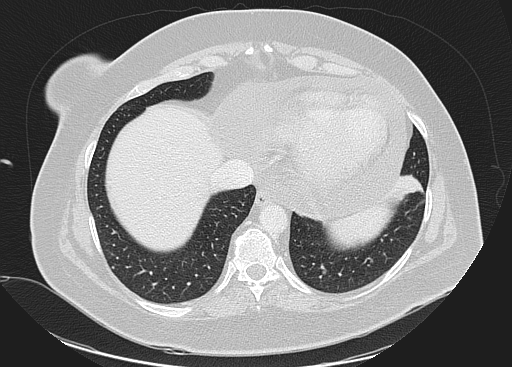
Chest CT, contrast-enhanced, axial slice, lung window.
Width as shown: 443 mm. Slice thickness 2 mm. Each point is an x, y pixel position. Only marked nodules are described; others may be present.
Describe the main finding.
This slice shows a lung nodule of about 0.6 x 0.5 cm in the lower zone of the left lung, posterior.
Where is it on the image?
Position: (323, 273).